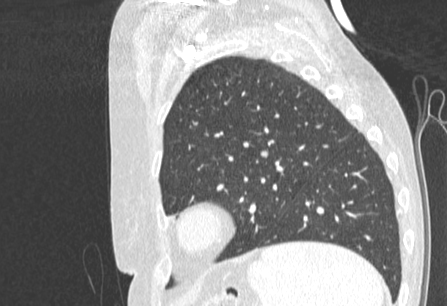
Chest CT, contrast-enhanced, sagittal reformat, lung window settings.
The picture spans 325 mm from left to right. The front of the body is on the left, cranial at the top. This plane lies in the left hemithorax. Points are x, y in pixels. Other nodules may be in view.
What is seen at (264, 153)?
Oval lung nodule in the mid zone of the left lung, about 7 by 5 mm.